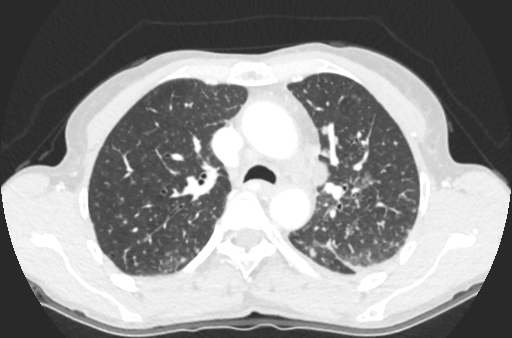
Chest CT, an overview slice, then enlarged views.
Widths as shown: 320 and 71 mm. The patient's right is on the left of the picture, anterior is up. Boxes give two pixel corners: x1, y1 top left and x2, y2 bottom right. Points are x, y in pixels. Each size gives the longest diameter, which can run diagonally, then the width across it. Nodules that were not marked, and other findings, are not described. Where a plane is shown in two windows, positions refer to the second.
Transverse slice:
Three nodules are seen on this slice. (1) Nodule, 3 mm, in the right upper lung, posterior, abutting the mediastinal or hilar structures, at (183, 260). (2) 3 mm nodule in the upper zone of the right lung, posteriorly, abutting the mediastinal or hilar structures, at (197, 250). (3) 6 by 4 mm solid nodule in the left upper lung, posterior, within x1=310 y1=248 x2=316 y2=257.
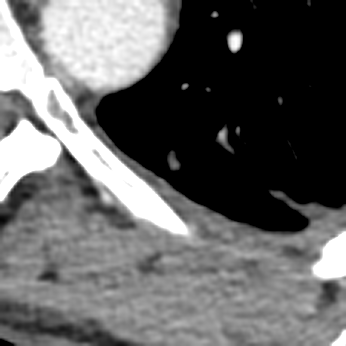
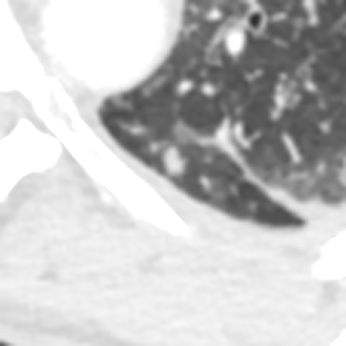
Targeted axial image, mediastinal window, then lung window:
Solid nodule in the left upper zone, about 6 by 4 mm. Location on the image: x1=165 y1=147 x2=186 y2=177.
IMPRESSION: Multiple pulmonary nodules in both lungs.